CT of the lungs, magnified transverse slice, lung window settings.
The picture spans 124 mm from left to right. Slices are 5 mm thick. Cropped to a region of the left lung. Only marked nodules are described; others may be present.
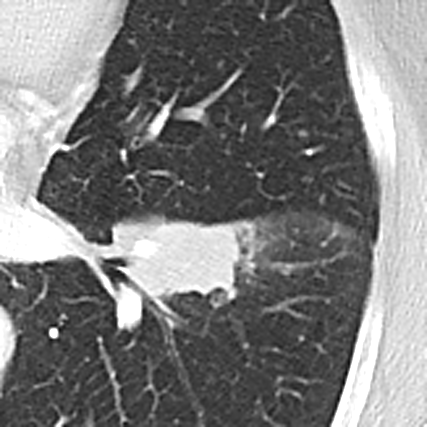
Description: This slice shows a solid lung mass of about 38 by 29 mm in the left lung.